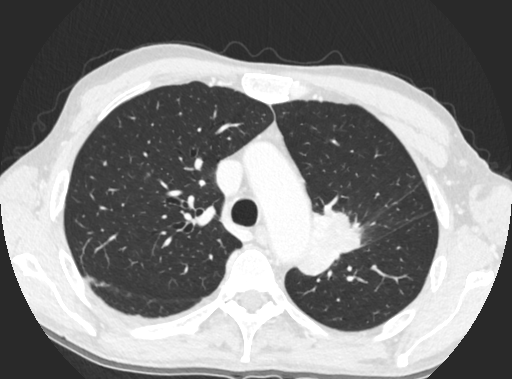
Chest CT, contrast-enhanced, axial slice, lung window.
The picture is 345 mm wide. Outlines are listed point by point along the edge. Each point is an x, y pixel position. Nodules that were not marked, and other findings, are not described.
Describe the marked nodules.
Two lesions are seen on this slice. (1) 3 mm lung nodule in the right upper zone, away from the chest wall, at (104, 162). (2) Solid mass, 51 by 38 mm, in the left upper lobe, abutting the mediastinal or hilar structures, outline 359,224 351,226 348,217 343,213 327,210 321,216 313,212 312,235 296,266 305,274 323,273 340,253 360,247.